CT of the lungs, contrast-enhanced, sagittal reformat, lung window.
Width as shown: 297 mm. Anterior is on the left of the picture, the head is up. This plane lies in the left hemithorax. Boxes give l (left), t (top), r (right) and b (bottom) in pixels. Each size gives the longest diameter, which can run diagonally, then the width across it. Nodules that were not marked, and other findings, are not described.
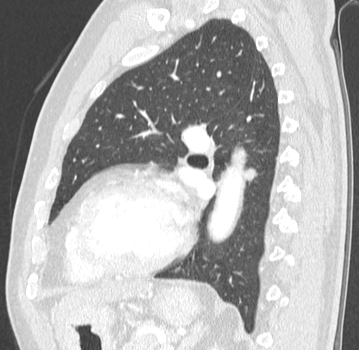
There is a solid lesion in the left mid zone, posteriorly, measuring about 1.2 x 1.0 cm. Its bounding box is l=246, t=168, r=257, b=181.